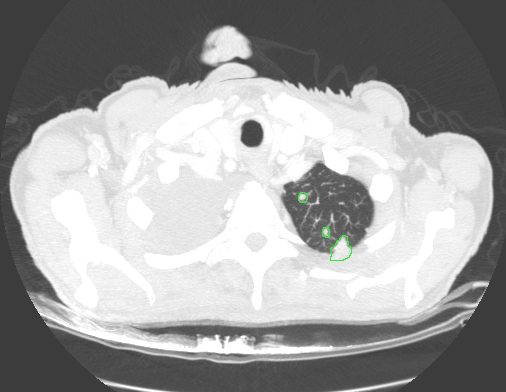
Thoracic CT, contrast-enhanced, 8 mm axial MIP, lung window (level -600, width 1600 HU).
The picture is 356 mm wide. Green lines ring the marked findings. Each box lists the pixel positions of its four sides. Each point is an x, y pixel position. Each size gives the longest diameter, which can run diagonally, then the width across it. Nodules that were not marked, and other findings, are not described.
Description: This projection shows three pulmonary nodules. (1) Nodule, 6 mm, in the left lung, within left=299, top=193, right=306, bottom=201. (2) Solid nodule, 6 x 4 mm, in the left lung, posteriorly, at (325, 232). (3) Solid nodule, 19 x 13 mm, in the left lung, posteriorly, within left=331, top=236, right=350, bottom=259.
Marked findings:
Three pulmonary nodules in the left lung, the largest 19 mm on this projection.